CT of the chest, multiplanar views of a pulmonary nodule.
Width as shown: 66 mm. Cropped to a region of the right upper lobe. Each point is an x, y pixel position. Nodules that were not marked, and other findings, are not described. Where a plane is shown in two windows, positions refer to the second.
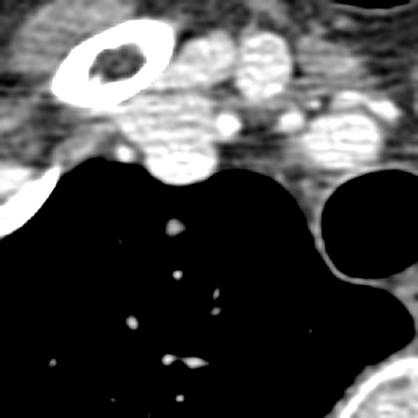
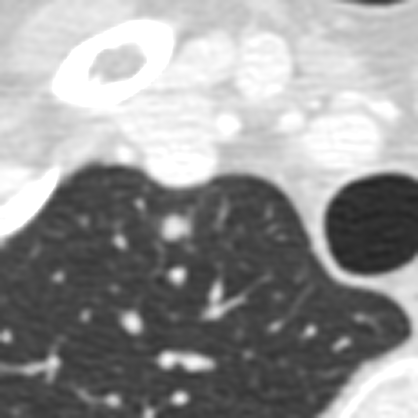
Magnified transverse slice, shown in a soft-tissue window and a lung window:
There is a pulmonary nodule in the right upper lobe, peripheral, measuring about 3 mm. It lies about 6 mm from the chest wall pleura. Location on the image: (177, 226).
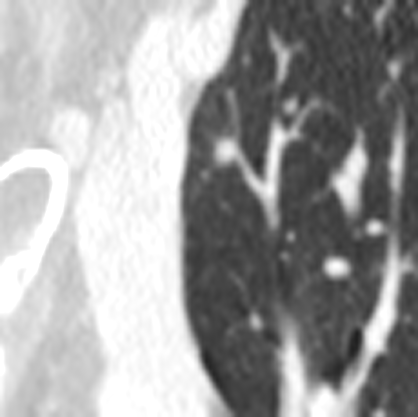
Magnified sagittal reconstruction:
Pulmonary nodule in the right upper lobe, about 4 mm. Location on the image: (227, 148).
Summary: Pulmonary nodule in the right upper lobe. It has a volume of about 24 mm³ and a craniocaudal extent of 4 mm.